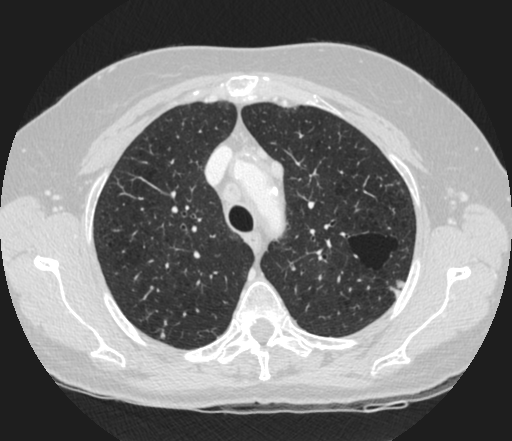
CT of the lungs, axial slice through the upper lungs, lung window (level -450, width 1500 HU).
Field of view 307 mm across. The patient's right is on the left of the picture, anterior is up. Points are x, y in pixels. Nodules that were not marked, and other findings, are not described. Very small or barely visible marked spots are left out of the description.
Findings: A nodule is seen in the right upper lung, posteriorly, close to the pleura; it measures about 4 mm on this slice. It lies about 2 mm from the chest wall pleura. It lies at (163, 336).
Summary: 4 mm nodule in the upper zone of the right lung.